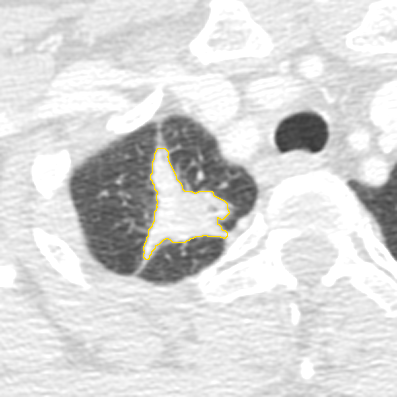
Chest CT, magnified transverse slice, lung window (level -600, width 1600 HU).
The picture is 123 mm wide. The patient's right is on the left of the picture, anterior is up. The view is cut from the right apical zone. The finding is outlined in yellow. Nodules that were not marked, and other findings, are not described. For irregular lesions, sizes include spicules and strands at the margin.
Description: This slice shows an irregular solid mass of about 34 x 26 mm in the apical zone of the right lung.
Summary: Solid mass in the right apical lung, 34 mm. A lung mass over 3 cm is treated as cancer until proven otherwise and usually needs PET/CT and tissue sampling.